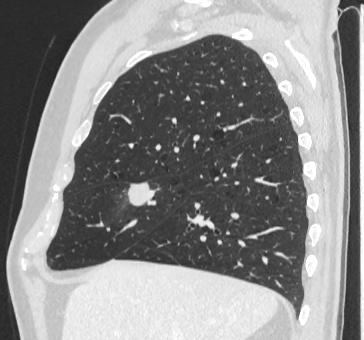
CT of the chest with intravenous contrast, sagittal reformat, lung window settings.
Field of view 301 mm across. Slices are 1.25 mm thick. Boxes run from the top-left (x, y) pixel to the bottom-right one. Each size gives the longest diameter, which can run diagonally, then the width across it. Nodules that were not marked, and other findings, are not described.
There is a solid nodule in the lung, measuring about 2.3 x 1.8 cm. It is of uniform soft-tissue density and hides the vessels within it. Location on the image: (128, 181) to (150, 206).